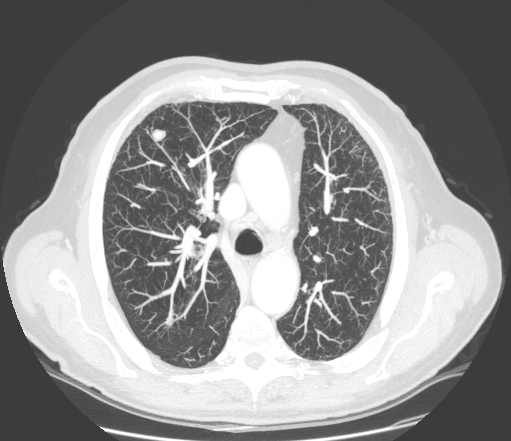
Thoracic CT with intravenous contrast, axial maximum intensity projection, 10 mm slab, lung window settings.
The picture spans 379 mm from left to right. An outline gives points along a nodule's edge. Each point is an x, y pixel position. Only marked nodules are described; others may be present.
Description: Rounded nodule in the right upper zone, anterior, about 12 x 10 mm. Outline: (157, 128) (151, 134) (155, 141) (161, 141) (165, 138) (166, 131).
Conclusion: 12 mm nodule in the upper zone of the right lung.